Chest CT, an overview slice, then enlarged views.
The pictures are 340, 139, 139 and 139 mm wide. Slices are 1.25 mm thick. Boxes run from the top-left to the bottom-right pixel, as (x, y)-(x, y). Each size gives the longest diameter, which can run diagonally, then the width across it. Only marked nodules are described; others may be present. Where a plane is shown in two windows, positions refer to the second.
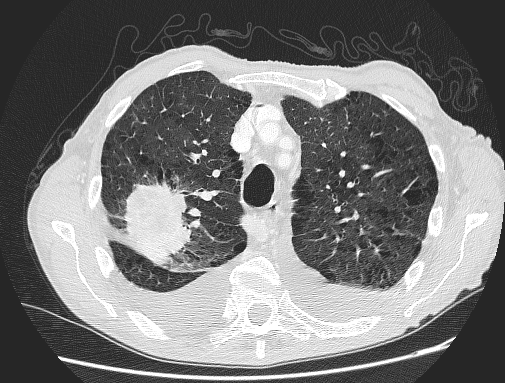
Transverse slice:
This slice shows a solid mass of about 66 x 46 mm in the right upper lobe. It lies within (125, 174)-(191, 270).
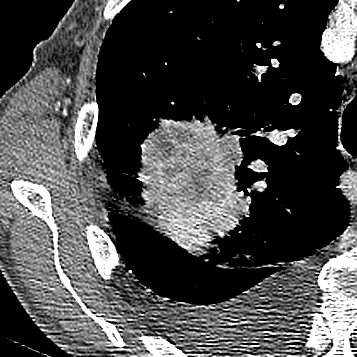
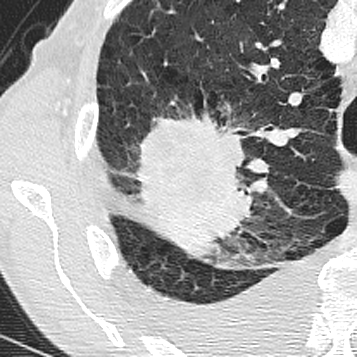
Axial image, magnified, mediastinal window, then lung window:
Solid mass in the lung, about 66 x 46 mm. Position: (138, 100)-(252, 266).
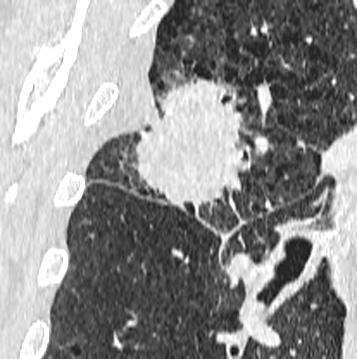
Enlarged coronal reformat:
This plane shows a solid mass of about 53 x 44 mm in the lung. Its bounding box is (136, 77)-(245, 206).
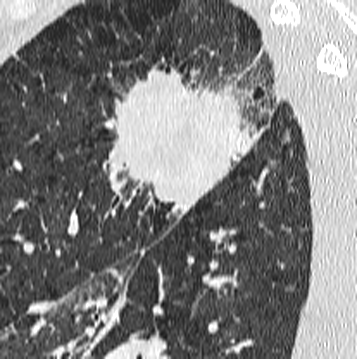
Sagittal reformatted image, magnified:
This plane shows a solid mass of about 63 x 56 mm in the lung. Position: (110, 68)-(260, 207).
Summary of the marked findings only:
Solid mass in the right upper lobe. It has a volume of about 64 mL and a craniocaudal extent of 65 mm.